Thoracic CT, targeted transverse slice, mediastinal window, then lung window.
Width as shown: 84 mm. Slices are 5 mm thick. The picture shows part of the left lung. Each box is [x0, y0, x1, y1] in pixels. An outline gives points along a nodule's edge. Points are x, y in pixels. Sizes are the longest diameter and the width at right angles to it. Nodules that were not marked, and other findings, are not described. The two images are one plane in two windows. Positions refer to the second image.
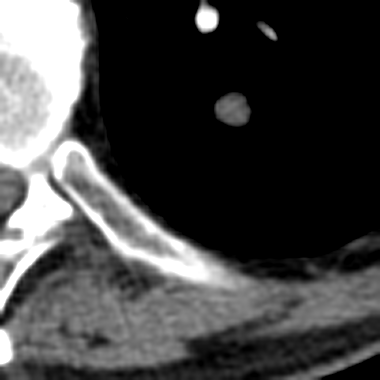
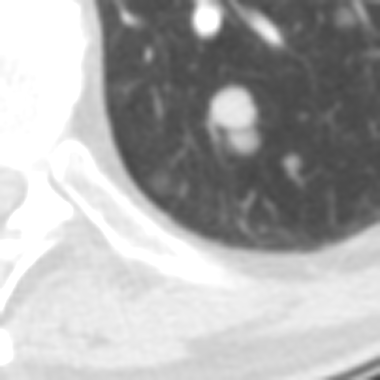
- Findings: There are three pulmonary nodules on this slice. (1) 1.7 x 1.3 cm nodule in the left lung, away from the chest wall, outline 220,83 208,94 203,117 214,133 229,137 231,153 245,157 262,148 262,129 256,122 258,99 246,83. (2) 0.6 x 0.5 cm nodule in the left lung, away from the chest wall, within [282, 151, 306, 172]. (3) 0.5 x 0.4 cm nodule in the left lung, away from the chest wall, within [335, 8, 353, 29].
- Impression: Three pulmonary nodules, the largest 1.7 cm on this slice.